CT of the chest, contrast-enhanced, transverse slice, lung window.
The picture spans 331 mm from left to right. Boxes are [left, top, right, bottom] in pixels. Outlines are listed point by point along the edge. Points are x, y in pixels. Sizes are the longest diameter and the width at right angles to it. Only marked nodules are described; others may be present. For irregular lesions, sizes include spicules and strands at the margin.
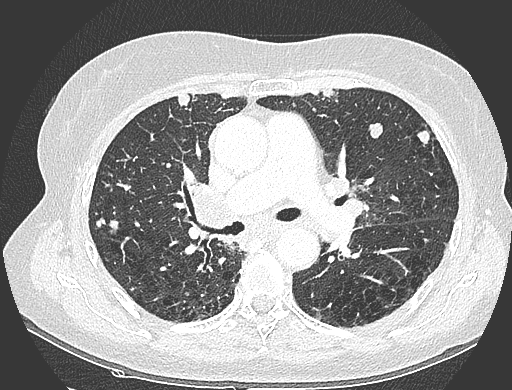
At least six nodules are seen on this slice. (1) 1.5 x 0.7 cm cluster of touching nodules or irregular nodule in the right mid zone, outline 96,222 98,227 100,227 102,223 114,229 118,229 119,222 115,220 112,220 108,226 102,217. (2) Pulmonary nodule, 0.4 x 0.4 cm, in the right mid lung, at (168, 165). (3) Pulmonary nodule, 0.9 x 0.8 cm, in the right mid lung, anteriorly, abutting the pleura, within [178, 94, 189, 106]. (4) 1.5 x 0.6 cm irregular nodule or cluster of touching nodules in the left mid zone, anteriorly, abutting the pleura, outline 334,91 330,88 311,94 313,96 316,96 320,92 322,92 324,96 330,97 334,94. (5) Pulmonary nodule, 1.1 x 1.0 cm, in the left mid lung, anterior, surrounded by aerated lung, outline 377,122 372,123 369,126 369,134 372,138 377,138 383,131 382,125. (6) Pulmonary nodule, 1.0 x 0.7 cm, in the left mid zone, anteriorly, close to the pleura, within [418, 131, 429, 144].